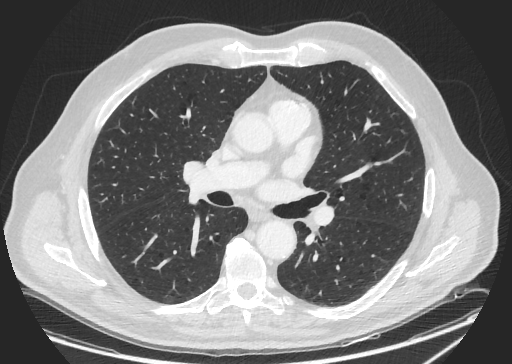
CT of the lungs with intravenous contrast, series of four axial images, cranial to caudal, lung window.
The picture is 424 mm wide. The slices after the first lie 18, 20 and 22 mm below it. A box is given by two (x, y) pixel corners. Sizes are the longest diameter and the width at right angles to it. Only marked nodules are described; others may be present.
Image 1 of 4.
No nodule is recorded at this level.
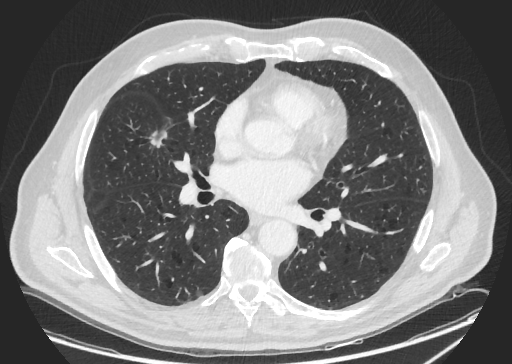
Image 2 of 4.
Solid nodule in the right lung, about 17 by 14 mm. Location on the image: (150, 130)-(167, 148).
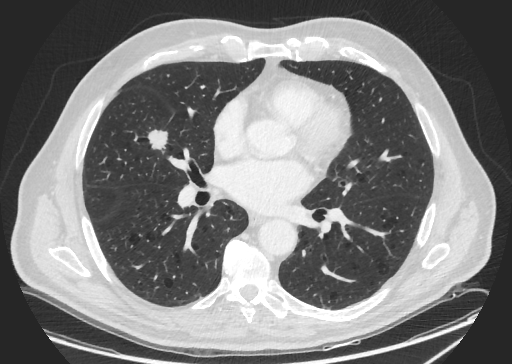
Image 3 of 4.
About 20 by 19 mm here. It is of uniform soft-tissue density and hides the vessels within it. Position: (147, 129)-(168, 150).
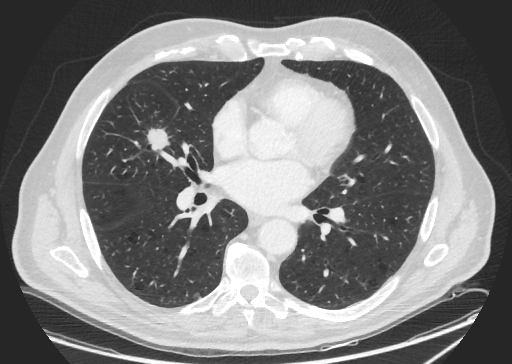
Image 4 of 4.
At this level it is about 22 by 21 mm. Location on the image: (146, 128)-(170, 150).
Conclusion: Solid nodule in the right lung, up to 22 mm on these images.